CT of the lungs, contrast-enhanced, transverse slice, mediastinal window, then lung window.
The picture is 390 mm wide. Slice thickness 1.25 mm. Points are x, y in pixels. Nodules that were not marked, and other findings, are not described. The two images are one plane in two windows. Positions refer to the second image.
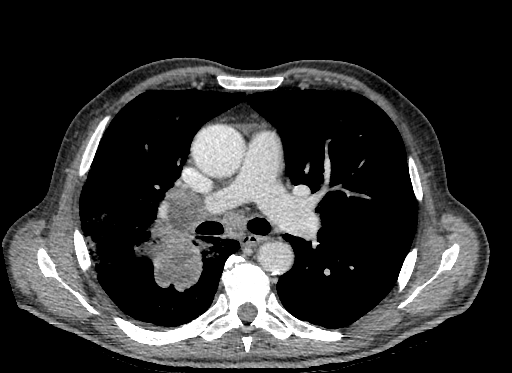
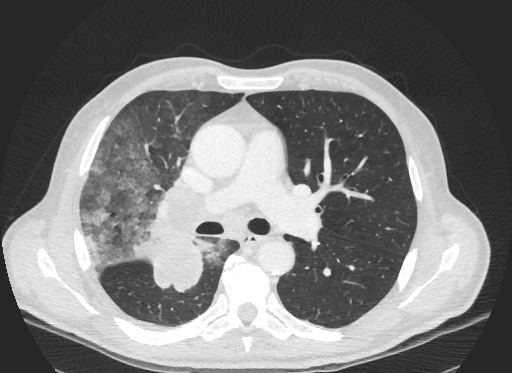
{"findings": "Solid mass in the right lung, posteriorly, abutting the mediastinal or hilar structures, about 4.1 x 3.7 cm.", "appearance": "It is of soft-tissue attenuation, about 40 HU.", "position": "It lies at (179, 264).", "impression": "Solid mass in the right lung, 4.1 cm."}